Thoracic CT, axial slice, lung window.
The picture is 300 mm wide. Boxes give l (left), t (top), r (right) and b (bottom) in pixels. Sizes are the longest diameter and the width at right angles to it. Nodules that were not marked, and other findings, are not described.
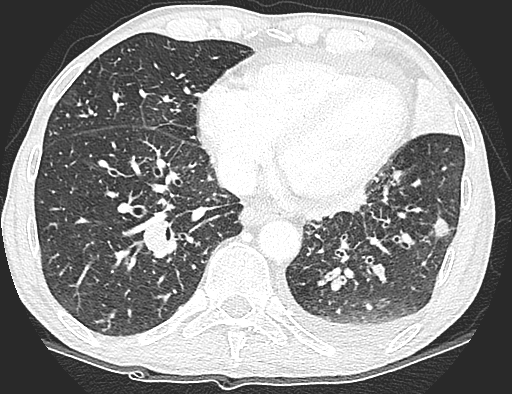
Findings: This slice shows a solid lung nodule of about 1.1 x 0.9 cm in the left lung, subpleural. Position: l=434, t=219, r=449, b=236.
IMPRESSION: Left lung: solid lung nodule, 1.1 cm.